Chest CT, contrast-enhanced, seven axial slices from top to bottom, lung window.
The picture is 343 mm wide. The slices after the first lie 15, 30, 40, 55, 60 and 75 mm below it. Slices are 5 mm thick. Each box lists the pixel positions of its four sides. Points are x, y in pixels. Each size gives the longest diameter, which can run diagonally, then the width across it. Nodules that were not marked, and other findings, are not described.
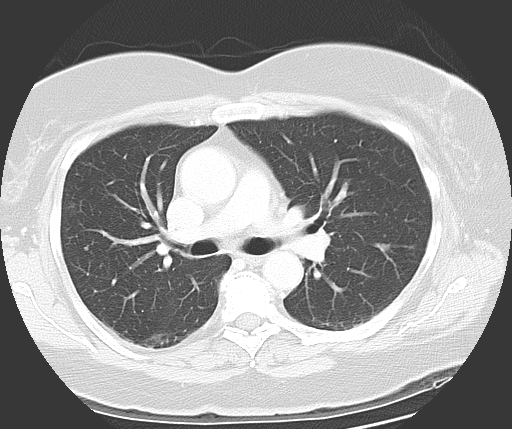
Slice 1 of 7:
Three nodules are seen on this slice. (1) 3 mm nodule in the right mid lung, at (85, 248). (2) 3 mm nodule in the left mid zone, surrounded by aerated lung, at (385, 236). (3) Nodule, 7 mm, in the left mid lung, away from the chest wall, within left=381, top=243, right=390, bottom=251.
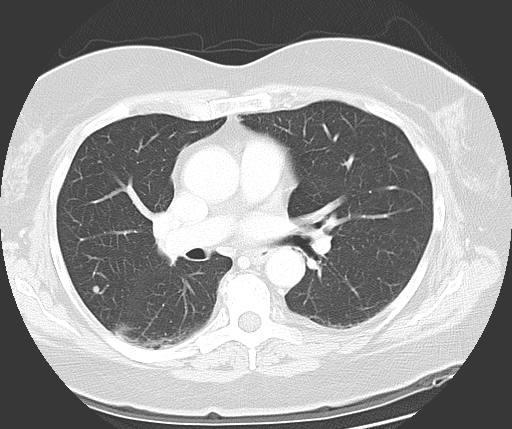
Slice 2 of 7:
There is a nodule in the right mid zone, posteriorly, subpleural, measuring about 6 mm. It lies within left=93, top=286, right=100, bottom=294.
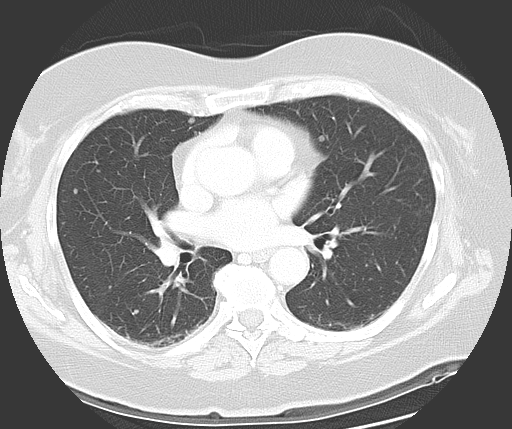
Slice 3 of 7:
This slice shows six pulmonary nodules. (1) Nodule, 4 mm, in the mid zone of the right lung, at (75, 191). (2) Nodule, 4 mm, in the right mid lung, anteriorly, away from the chest wall, at (98, 171). (3) 3 mm nodule in the mid zone of the right lung, posteriorly, away from the chest wall, at (110, 287). (4) Nodule, 5 by 3 mm, in the right mid zone, posteriorly, away from the chest wall, at (137, 311). (5) Nodule, 6 by 4 mm, in the right mid lung, anterior, within left=186, top=118, right=195, bottom=124. (6) 6 mm nodule in the mid zone of the left lung, anteriorly, within left=318, top=135, right=326, bottom=141.
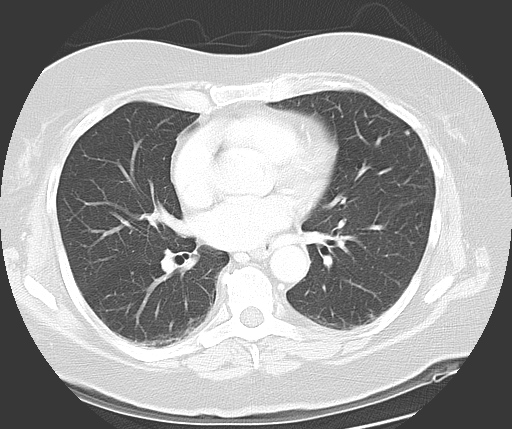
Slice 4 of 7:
There are two pulmonary nodules on this slice. (1) 4 mm nodule in the left lung, posteriorly, within left=370, top=314, right=376, bottom=320. (2) Nodule, 4 mm, in the left lung, anterior, subpleural, at (407, 133).
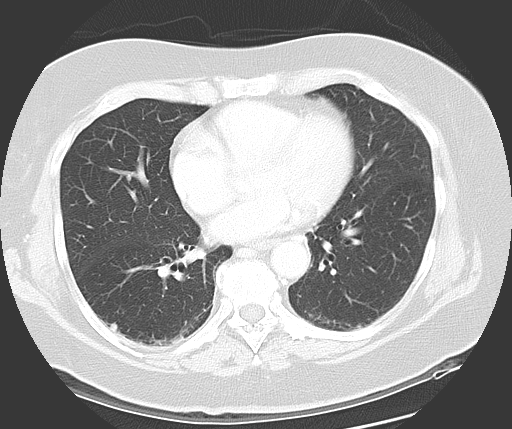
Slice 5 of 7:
This slice shows a nodule of about 6 mm in the right lower zone, posteriorly, against the costal pleura. It lies within left=111, top=322, right=118, bottom=331.
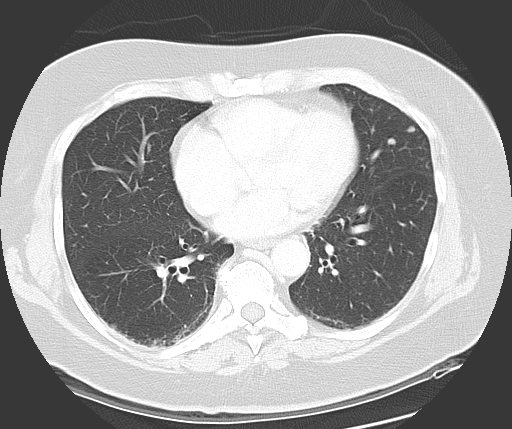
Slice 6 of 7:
There are two pulmonary nodules on this slice. (1) 6 mm nodule in the left lower lung, anterior, away from the chest wall, within left=387, top=138, right=395, bottom=144. (2) Nodule, 6 mm, in the left lower lung, anterior, peripheral, within left=407, top=126, right=415, bottom=133.
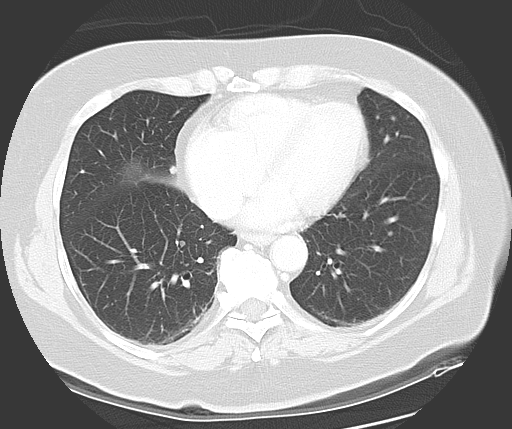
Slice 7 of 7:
There are three pulmonary nodules on this slice. (1) Nodule, 6 mm, in the right lower zone, within left=170, top=166, right=177, bottom=174. (2) 4 mm nodule in the left lower zone, surrounded by aerated lung, at (391, 233). (3) Nodule, 4 mm, in the lower zone of the left lung, anterior, subpleural, at (393, 118).
Summary: Multiple pulmonary nodules in both lungs.